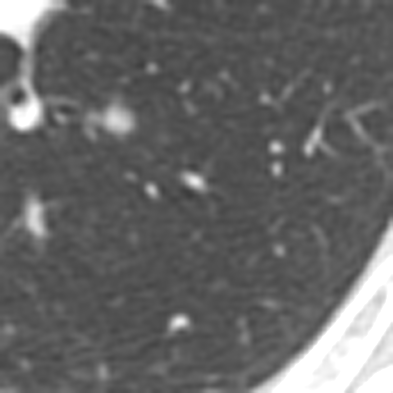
Chest CT, four enlarged axial slices from top to bottom, lung window settings.
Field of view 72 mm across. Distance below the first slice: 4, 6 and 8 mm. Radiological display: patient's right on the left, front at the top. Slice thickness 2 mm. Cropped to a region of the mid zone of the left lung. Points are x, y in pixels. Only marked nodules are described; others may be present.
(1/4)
There is a solid nodule in the left mid zone, measuring about 6 mm. This slice passes near its upper edge. Location on the image: (123, 122).
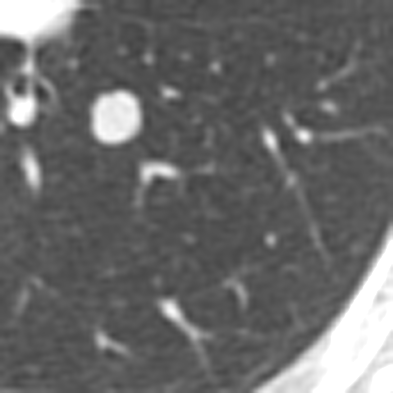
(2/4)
There is a rounded solid nodule in the mid zone of the left lung, surrounded by aerated lung, measuring about 10 x 9 mm. It is dense throughout, with no ground-glass part.
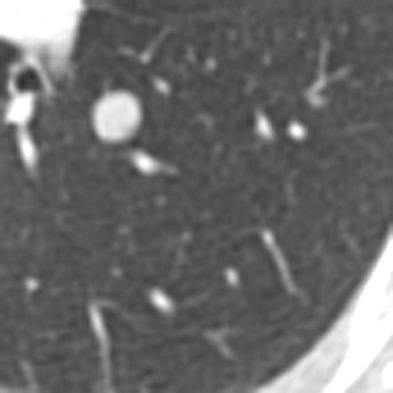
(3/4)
A solid nodule is seen in the left mid zone, surrounded by aerated lung; it measures about 11 x 10 mm on this slice.
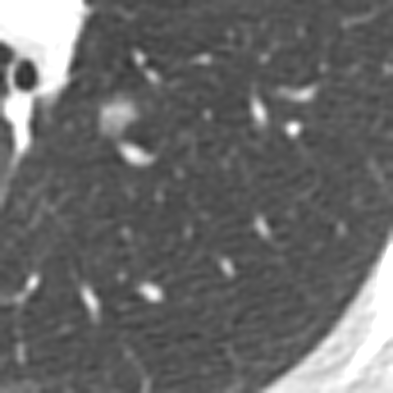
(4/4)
A solid nodule is seen in the mid zone of the left lung; it measures about 7 x 5 mm on this slice. It is larger on the slices above. It lies at (118, 116).
IMPRESSION: Solid nodule in the left mid zone. It is 11 x 10 mm at its widest and spans 11 mm craniocaudally.